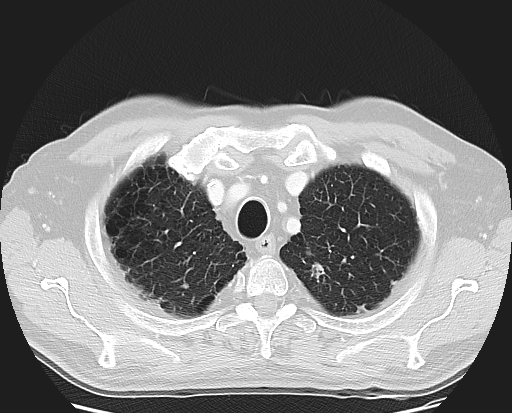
Thoracic CT with intravenous contrast, whole-chest slice followed by magnified views.
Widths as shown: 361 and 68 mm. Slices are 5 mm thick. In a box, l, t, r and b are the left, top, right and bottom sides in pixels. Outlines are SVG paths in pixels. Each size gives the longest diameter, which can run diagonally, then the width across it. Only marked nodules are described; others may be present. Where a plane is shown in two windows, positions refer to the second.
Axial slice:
This slice shows a nodule of about 12 x 9 mm in the apical zone of the left lung, posteriorly, surrounded by aerated lung. Location on the image: l=312, t=263, r=324, b=279.
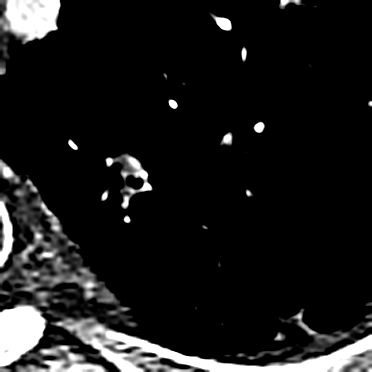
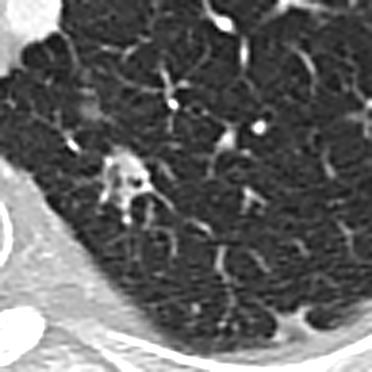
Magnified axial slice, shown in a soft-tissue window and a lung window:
Nodule in the left apical zone, surrounded by aerated lung, about 12 x 9 mm. Its outline runs through M132 150L116 154L104 166V193L126 214L152 193V174Z.
IMPRESSION: Nodule in the apical zone of the left lung, up to 12 mm on these images.